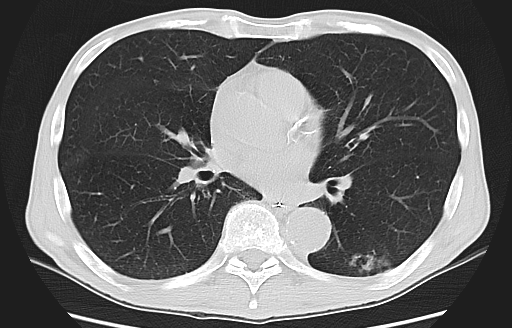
Chest CT, axial image, lung window (level -450, width 1500 HU).
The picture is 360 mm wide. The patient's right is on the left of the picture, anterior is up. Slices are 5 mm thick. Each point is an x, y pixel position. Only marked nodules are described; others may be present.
Mass in the left lung, posterior, about 27 x 15 mm. Position: (368, 261).